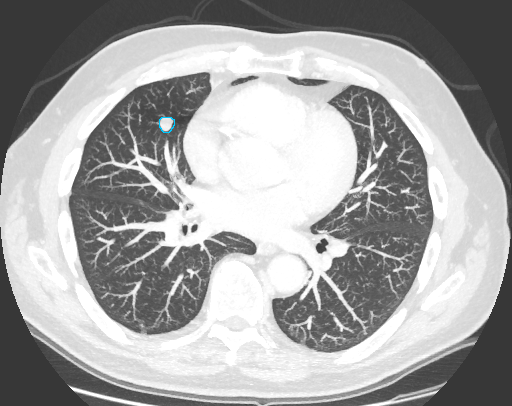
Chest CT with intravenous contrast, 8 mm axial MIP, lung window.
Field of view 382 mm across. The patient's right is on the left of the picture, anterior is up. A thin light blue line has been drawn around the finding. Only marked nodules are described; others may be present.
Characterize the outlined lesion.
A solid lung nodule is seen in the right mid lung, anterior; it measures about 11 by 10 mm on this projection.